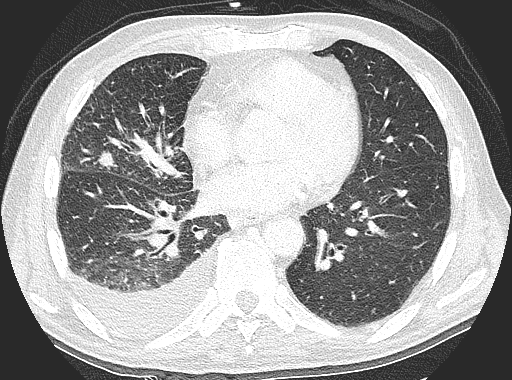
CT of the lungs, axial image, lung window (level -550, width 1400 HU).
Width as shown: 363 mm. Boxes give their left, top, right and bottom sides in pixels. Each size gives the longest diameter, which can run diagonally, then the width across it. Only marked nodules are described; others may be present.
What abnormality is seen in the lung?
There is a solid nodule in the right lung, away from the chest wall, measuring about 1.1 x 1.0 cm.
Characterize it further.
It is of uniform soft-tissue density and hides the vessels within it.
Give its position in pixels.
Location on the image: left=99, top=151, right=114, bottom=165.